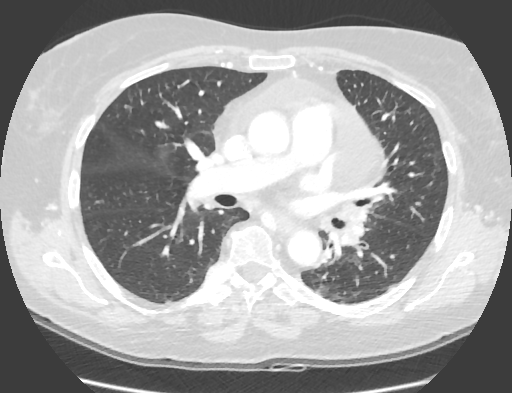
CT of the chest, series of six axial images, cranial to caudal, lung window.
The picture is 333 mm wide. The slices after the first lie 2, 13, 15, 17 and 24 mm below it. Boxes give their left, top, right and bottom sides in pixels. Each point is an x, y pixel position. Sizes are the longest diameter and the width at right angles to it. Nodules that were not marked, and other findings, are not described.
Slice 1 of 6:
Irregular solid mass in the left mid zone, against the mediastinum or hilum, about 3.0 x 2.2 cm. It lies within left=337, top=206, right=368, bottom=245.
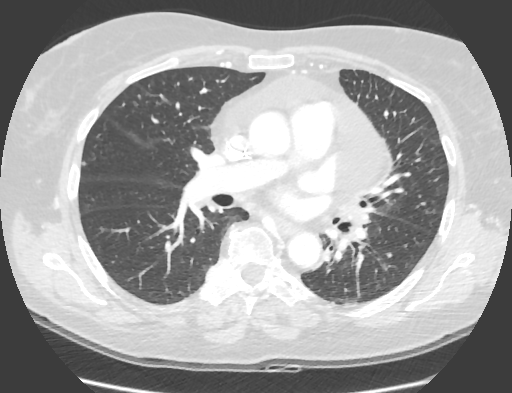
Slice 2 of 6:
Solid mass in the left mid zone, about 1.8 x 1.5 cm. Location on the image: left=344, top=208, right=369, bottom=231.
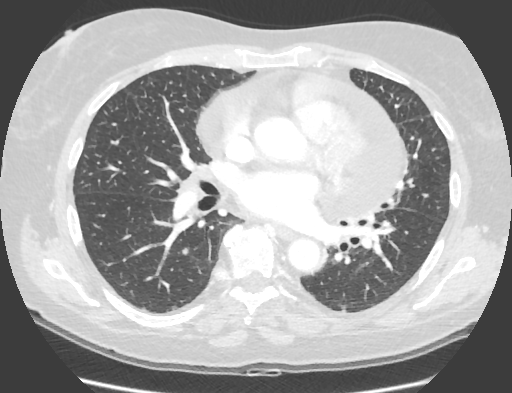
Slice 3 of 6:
A solid nodule is seen in the right lung, posterior; it measures about 0.5 x 0.4 cm on this slice. It lies within left=183, top=248, right=189, bottom=255.
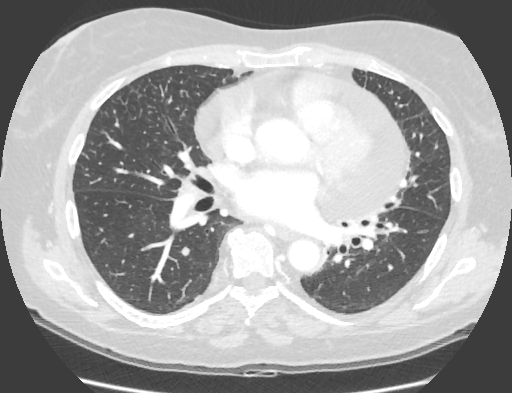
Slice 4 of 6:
There is a solid nodule in the right lung, posteriorly, surrounded by aerated lung, measuring about 0.6 x 0.5 cm. It lies within left=182, top=247, right=189, bottom=255.
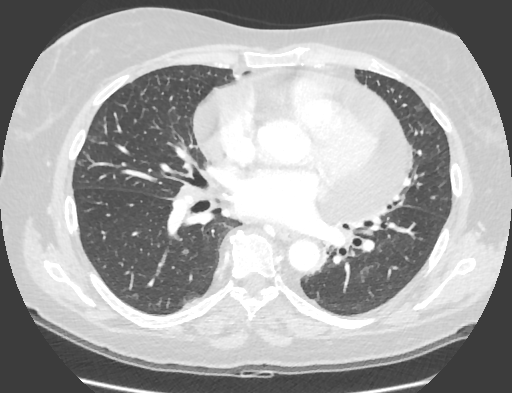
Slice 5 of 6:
A solid nodule is seen in the right lung, posterior; it measures about 0.4 x 0.3 cm on this slice. Position: (186, 251).
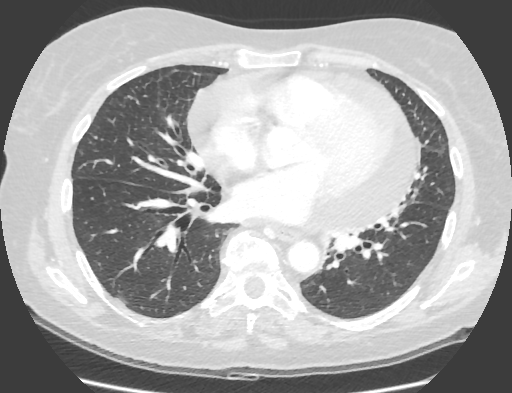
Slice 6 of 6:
No nodule is marked on this slice.
Summary: These slices show two nodules, one in each lung.